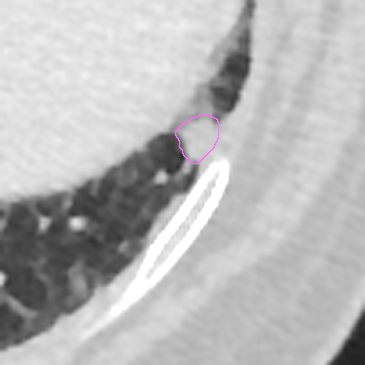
CT of the chest, targeted transverse slice, lung window (level -450, width 1500 HU).
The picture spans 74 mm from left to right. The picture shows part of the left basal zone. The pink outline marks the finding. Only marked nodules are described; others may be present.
FINDINGS: There is a solid lung nodule in the left basal zone, measuring about 10 by 8 mm. It is of uniform soft-tissue density and hides the vessels within it.
IMPRESSION: 10 mm solid lung nodule in the left basal lung.